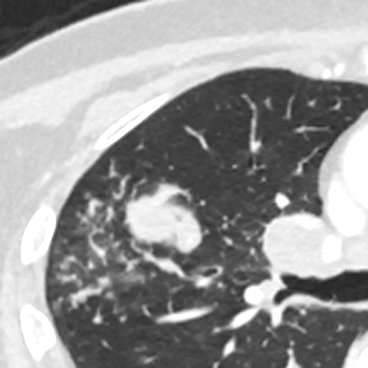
CT of the lungs, series of seven enlarged axial images, cranial to caudal, lung window.
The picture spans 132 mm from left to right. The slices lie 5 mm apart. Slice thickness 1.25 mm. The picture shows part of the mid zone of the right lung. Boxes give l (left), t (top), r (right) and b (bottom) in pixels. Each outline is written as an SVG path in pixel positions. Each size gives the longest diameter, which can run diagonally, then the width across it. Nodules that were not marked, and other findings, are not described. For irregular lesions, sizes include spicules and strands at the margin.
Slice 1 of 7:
Solid nodule in the right mid zone, about 28 by 22 mm. Position: l=127, t=186, r=200, b=251.
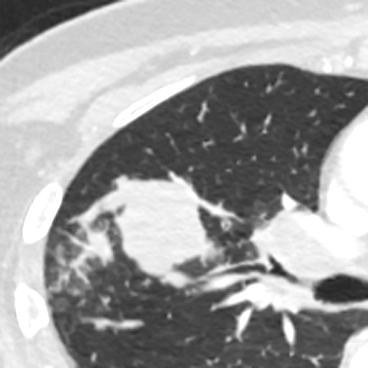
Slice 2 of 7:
There is a solid mass in the mid zone of the right lung, measuring about 55 by 40 mm. Outline: M117 180L79 219L85 227L100 204L124 203L125 250L181 284L171 264L210 248L196 206L231 214L172 174V184Z.
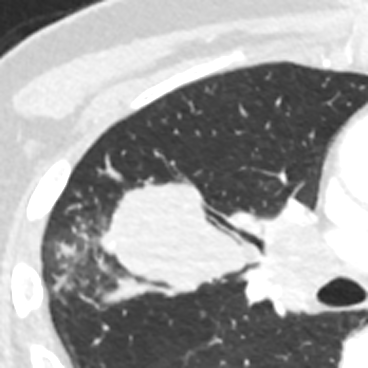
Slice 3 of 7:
Solid mass in the right mid zone, about 54 by 41 mm. It lies within l=102, t=184, r=244, b=299.
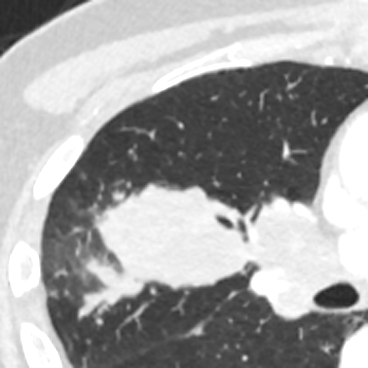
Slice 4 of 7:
This slice shows a solid mass of about 68 by 47 mm in the right mid lung. It is of uniform soft-tissue density and hides the vessels within it. Position: l=81, t=188, r=249, b=316.
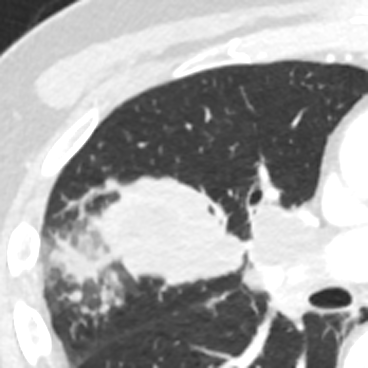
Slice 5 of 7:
This slice shows a solid mass of about 70 by 39 mm in the mid zone of the right lung. Location on the image: l=51, t=180, r=246, b=285.
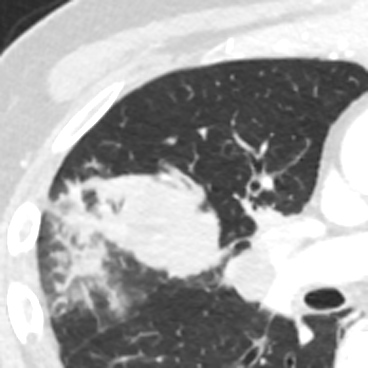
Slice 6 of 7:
A solid mass is seen in the right mid lung; it measures about 61 by 36 mm on this slice. It lies within l=61, t=171, r=222, b=276.
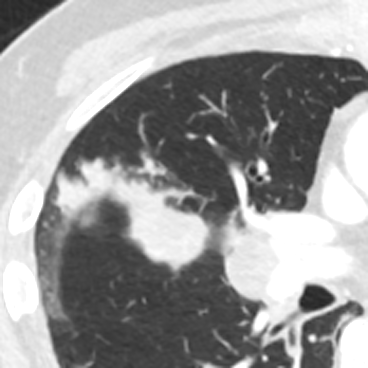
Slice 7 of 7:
A solid mass is seen in the right mid zone; it measures about 57 by 23 mm on this slice. Its outline runs through M59 181L58 202L70 208L112 187L157 259L181 263L202 246L199 218L165 209L146 184H113L99 162L83 165L86 187Z.
Conclusion: Solid mass in the right mid lung, up to 70 mm on these images.